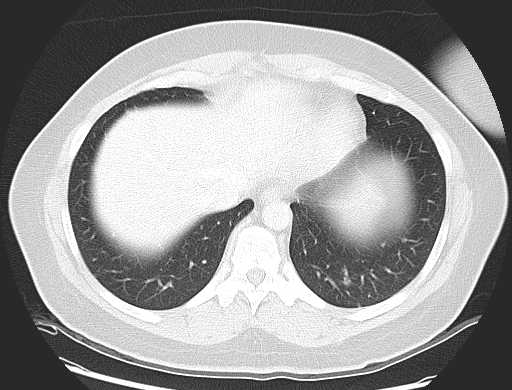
Thoracic CT, contrast-enhanced, axial image, lung window.
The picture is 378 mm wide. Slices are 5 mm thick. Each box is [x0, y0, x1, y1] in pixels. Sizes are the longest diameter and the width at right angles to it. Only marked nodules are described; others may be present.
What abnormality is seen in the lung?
There is a nodule in the left lower lobe, posteriorly, measuring about 7 mm.
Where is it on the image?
It lies within [343, 277, 352, 286].